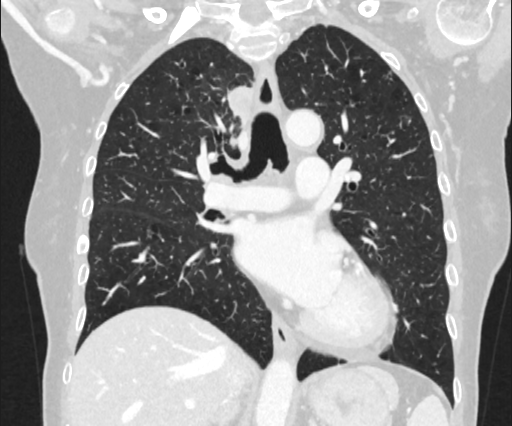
Thoracic CT with intravenous contrast, coronal reformatted image, lung window settings.
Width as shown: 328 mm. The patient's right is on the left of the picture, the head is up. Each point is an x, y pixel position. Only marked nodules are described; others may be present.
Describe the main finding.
A solid lung nodule is seen in the right upper lobe; it measures about 2.3 x 1.7 cm on this plane.
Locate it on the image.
It lies at (240, 99).